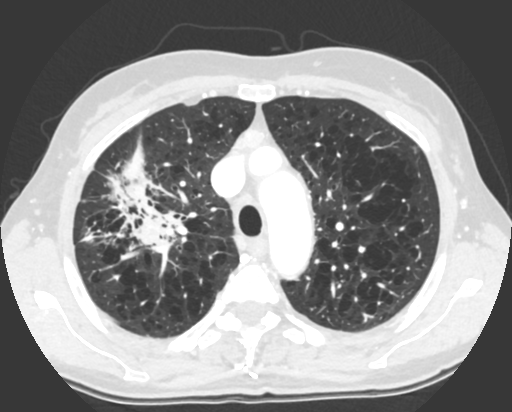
Chest CT, contrast-enhanced, an overview slice, then enlarged views.
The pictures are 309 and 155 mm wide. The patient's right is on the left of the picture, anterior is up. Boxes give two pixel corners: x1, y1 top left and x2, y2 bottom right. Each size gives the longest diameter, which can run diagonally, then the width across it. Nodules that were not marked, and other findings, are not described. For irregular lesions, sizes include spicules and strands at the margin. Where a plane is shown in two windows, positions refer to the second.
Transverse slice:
There is an irregularly shaped solid mass in the right upper lobe, measuring about 77 by 41 mm. Its bounding box is x1=109 y1=146 x2=186 y2=271.
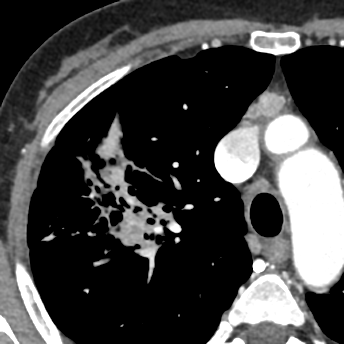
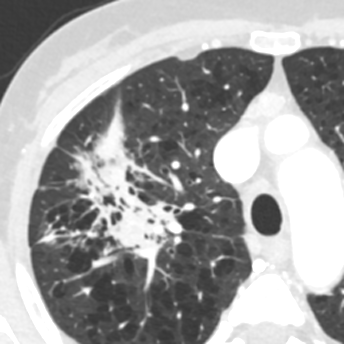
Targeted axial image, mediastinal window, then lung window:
A solid mass is seen in the right upper lobe; it measures about 77 by 41 mm on this slice. It contains a lucency, either an air bronchogram or cavitation. Its bounding box is x1=77 y1=115 x2=180 y2=282.
Impression: Solid mass in the right upper lobe, up to 77 mm on these images.